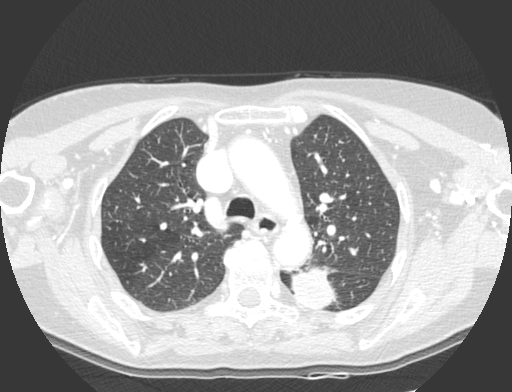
CT of the chest, axial image, lung window (level -600, width 1500 HU).
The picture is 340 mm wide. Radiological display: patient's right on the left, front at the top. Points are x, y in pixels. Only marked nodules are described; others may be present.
On this image: A solid lung mass is seen in the upper zone of the left lung, posterior; it measures about 33 x 29 mm on this slice. Location on the image: (312, 289).
IMPRESSION: Left upper lung: solid lung mass, 33 mm.